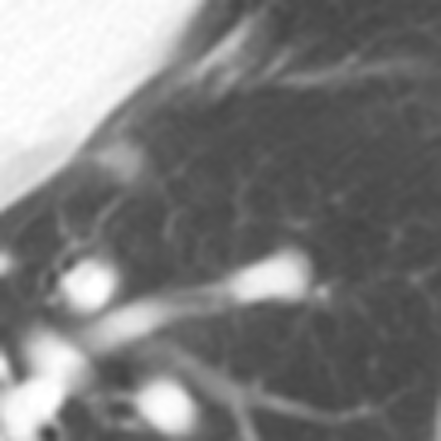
Thoracic CT, enlarged axial image, lung window.
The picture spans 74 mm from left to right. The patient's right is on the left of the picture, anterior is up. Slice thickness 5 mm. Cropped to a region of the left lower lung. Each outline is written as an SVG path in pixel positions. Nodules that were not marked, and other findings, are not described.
Description: Pulmonary nodule in the left lower zone, about 10 by 6 mm. Outline: M89 156L124 183L134 182L144 166L126 150H96Z.